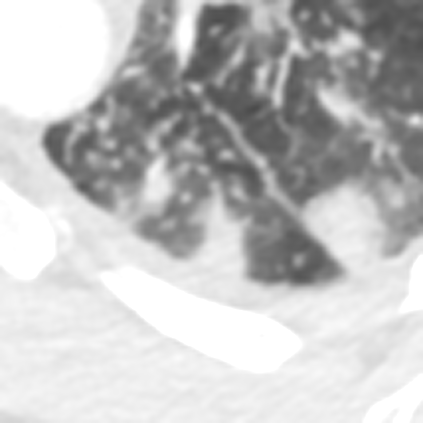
Chest CT, axial image, magnified, lung window settings.
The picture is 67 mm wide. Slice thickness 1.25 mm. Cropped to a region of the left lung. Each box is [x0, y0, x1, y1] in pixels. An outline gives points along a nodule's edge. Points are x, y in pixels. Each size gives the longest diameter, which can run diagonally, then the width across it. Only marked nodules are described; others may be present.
Description: There are three pulmonary nodules on this slice. (1) Lesion, 8 x 5 mm, in the left lung, outline 163,162 155,163 146,177 142,205 148,212 163,212 173,190 173,172. (2) Lesion, 15 x 10 mm, in the left lung, outline 207,198 189,262 261,275 252,266 228,203. (3) Lesion, 15 x 13 mm, in the left lung, within [300, 182, 386, 274].
Summary: Multiple pulmonary nodules, up to 15 mm here.